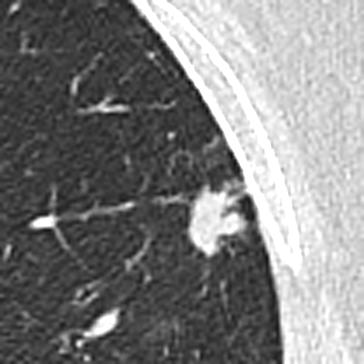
CT of the chest, three magnified axial slices from top to bottom, lung window.
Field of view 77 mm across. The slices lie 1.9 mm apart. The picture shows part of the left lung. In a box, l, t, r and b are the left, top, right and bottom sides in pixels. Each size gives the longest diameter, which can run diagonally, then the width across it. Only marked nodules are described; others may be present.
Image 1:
There is a solid pulmonary nodule in the left lung, measuring about 15 x 13 mm. It is dense throughout, with no ground-glass part. Location on the image: l=189, t=190, r=247, b=260.
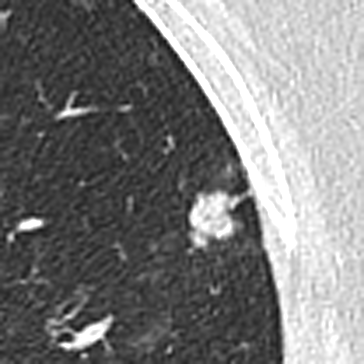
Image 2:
There is a solid pulmonary nodule in the left lung, measuring about 15 x 12 mm. Position: l=186, t=189, r=240, b=254.
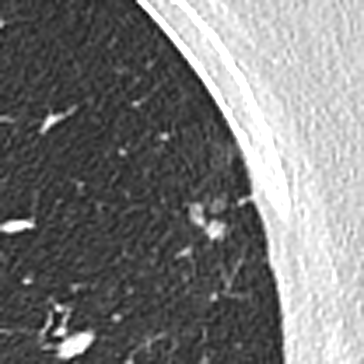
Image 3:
There is a solid pulmonary nodule in the left lung, measuring about 10 x 8 mm. Its bounding box is l=193, t=200, r=230, b=240.
Impression: Solid pulmonary nodule in the left lung, up to 15 mm on these images.